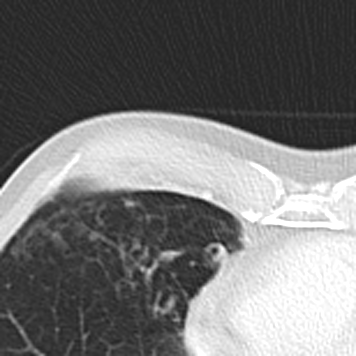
Thoracic CT, targeted axial slice, lung window.
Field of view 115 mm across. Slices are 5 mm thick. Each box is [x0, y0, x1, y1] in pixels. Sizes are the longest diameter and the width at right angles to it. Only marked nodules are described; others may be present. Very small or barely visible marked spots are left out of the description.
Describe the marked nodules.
At least four nodules are seen on this slice. (1) Nodule, 4 by 2 mm, within [89, 233, 98, 242]. (2) 5 mm nodule, within [125, 199, 138, 209]. (3) Nodule, 5 by 3 mm, within [166, 296, 175, 311]. (4) 7 mm irregular nodule or cluster of touching nodules, within [208, 245, 228, 263].